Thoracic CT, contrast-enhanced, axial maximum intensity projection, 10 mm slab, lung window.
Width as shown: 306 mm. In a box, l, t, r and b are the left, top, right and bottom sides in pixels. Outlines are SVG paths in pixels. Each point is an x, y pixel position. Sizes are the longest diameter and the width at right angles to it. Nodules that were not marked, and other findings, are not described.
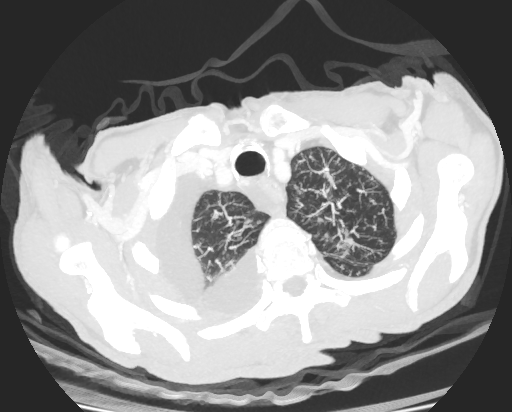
FINDINGS: This projection shows at least three nodules. (1) Pulmonary nodule, 7 x 4 mm, within l=294, t=184, r=303, b=194. (2) Pulmonary nodule, 4 mm, in the left upper lobe, at (327, 235). (3) Cluster of touching nodules or irregular nodule, 15 x 9 mm, in the left upper lobe, posteriorly, outline M346 230L344 233L345 240L341 244L344 243L348 247L342 252L348 254V249L356 243L354 239L348 235V231Z.
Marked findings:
Multiple pulmonary nodules, up to 15 mm here.